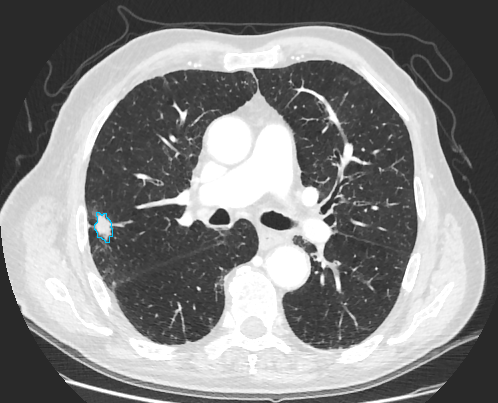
Chest CT, contrast-enhanced, transverse slice, lung window.
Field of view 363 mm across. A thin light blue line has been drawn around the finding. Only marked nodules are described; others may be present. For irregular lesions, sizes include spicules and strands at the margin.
FINDINGS: A solid nodule is seen in the mid zone of the right lung, close to the pleura; it measures about 2.2 x 1.2 cm on this slice. It is of uniform soft-tissue density and hides the vessels within it.